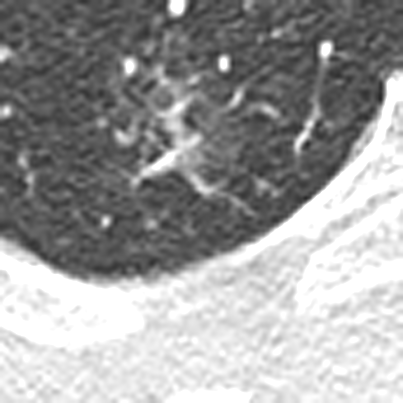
Thoracic CT, enlarged axial slice, lung window.
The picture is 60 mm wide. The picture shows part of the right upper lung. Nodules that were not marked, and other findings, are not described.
- Findings: Subsolid lung nodule in the right upper lung, about 11 by 6 mm.